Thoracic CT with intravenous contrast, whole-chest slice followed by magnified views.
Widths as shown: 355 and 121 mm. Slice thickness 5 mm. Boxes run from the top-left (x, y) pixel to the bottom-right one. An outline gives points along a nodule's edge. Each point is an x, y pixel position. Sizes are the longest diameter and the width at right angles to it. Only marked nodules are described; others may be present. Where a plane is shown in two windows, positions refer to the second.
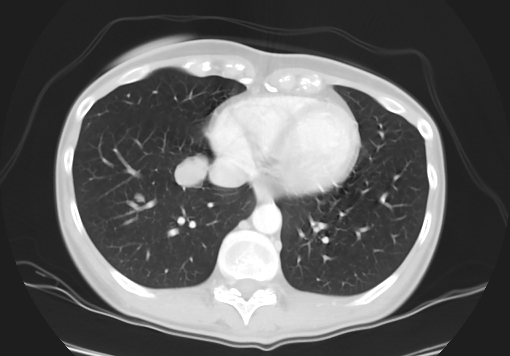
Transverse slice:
Two nodules are seen on this slice. (1) Nodule, 0.8 x 0.6 cm, in the right lower lung, surrounded by aerated lung, within (135, 193) to (145, 202). (2) 3.0 x 2.2 cm solid nodule in the lower zone of the right lung, outline 207,155 203,153 197,153 184,159 175,169 175,182 183,188 192,188 199,186 204,180 209,167 209,159.
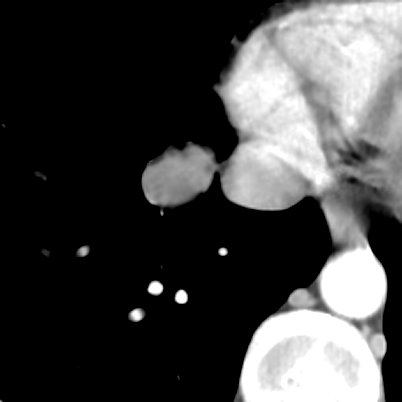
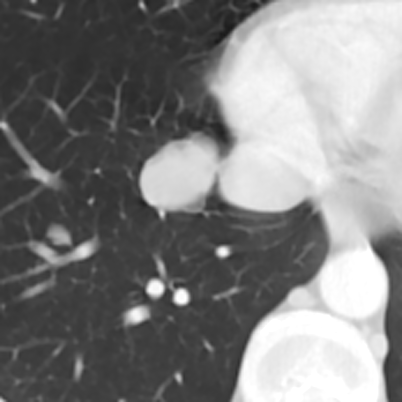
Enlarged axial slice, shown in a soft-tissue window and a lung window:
There are two pulmonary nodules on this slice. (1) Nodule, 0.8 x 0.6 cm, in the right lung, surrounded by aerated lung, outline 50,226 51,241 61,246 68,246 73,241 66,227 60,224. (2) 3.0 x 2.2 cm solid nodule in the right lower zone, outline 215,136 207,132 192,132 162,146 141,169 141,199 161,214 180,214 197,209 209,195 221,164 221,147.
Impression: These slices show multiple nodules in the right lung.